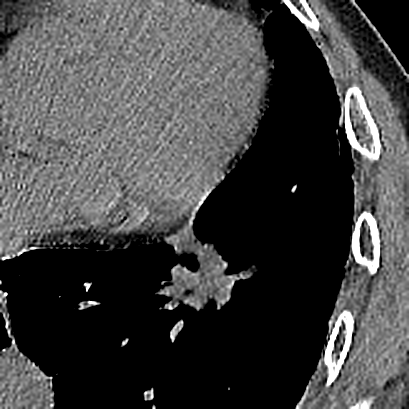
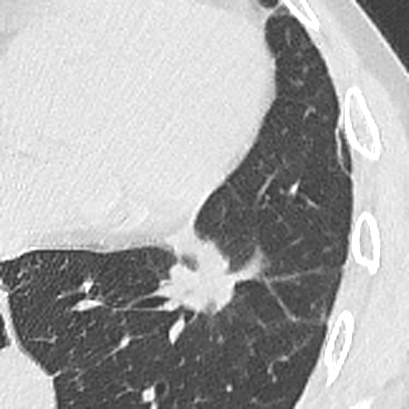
CT of the chest, enlarged transverse slice, shown in a soft-tissue window and a lung window.
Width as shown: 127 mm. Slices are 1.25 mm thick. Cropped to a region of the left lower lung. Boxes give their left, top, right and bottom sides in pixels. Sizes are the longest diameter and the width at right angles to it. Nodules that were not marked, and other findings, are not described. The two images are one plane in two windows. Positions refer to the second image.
Findings: Solid pulmonary nodule in the left lower zone, about 28 by 25 mm. It is of uniform soft-tissue density and hides the vessels within it. On the soft-tissue window it remains visible, about 10 HU. It lies within left=157, top=228, right=236, bottom=312.
Conclusion: Solid pulmonary nodule in the left lower lung, 28 mm.